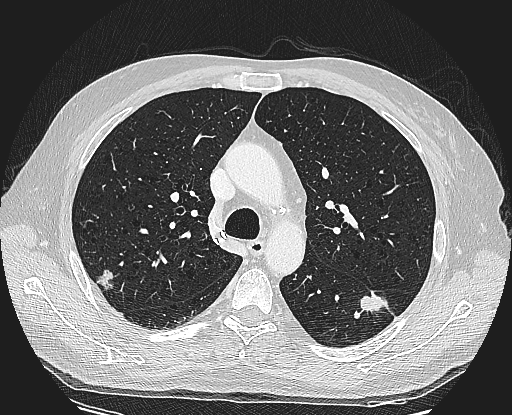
CT of the chest, an overview slice, then enlarged views.
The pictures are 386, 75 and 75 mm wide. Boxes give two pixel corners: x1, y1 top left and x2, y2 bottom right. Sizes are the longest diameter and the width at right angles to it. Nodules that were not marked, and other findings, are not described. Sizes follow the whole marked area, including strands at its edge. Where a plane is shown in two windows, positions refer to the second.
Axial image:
There are two pulmonary nodules on this slice. (1) 17 x 15 mm nodule in the right upper lung, posterior, within x1=96 y1=269 x2=114 y2=291. (2) 20 x 16 mm mass in the left lung, posteriorly, within x1=361 y1=291 x2=385 y2=314.
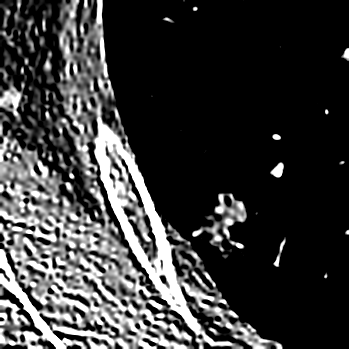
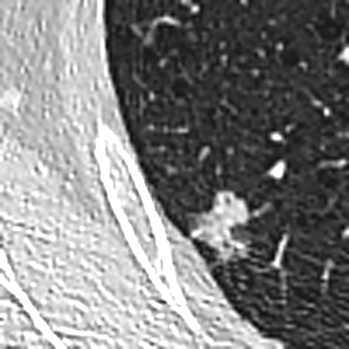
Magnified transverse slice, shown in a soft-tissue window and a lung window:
There is a nodule in the right upper zone, measuring about 17 x 15 mm. Position: x1=188 y1=188 x2=254 y2=266.
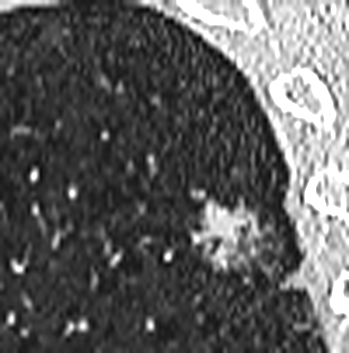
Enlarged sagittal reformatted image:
A nodule is seen in the upper zone of the right lung; it measures about 16 x 14 mm on this plane. Location on the image: x1=189 y1=208 x2=263 y2=265.
Summary: Two nodules are seen on these slices, one in each lung.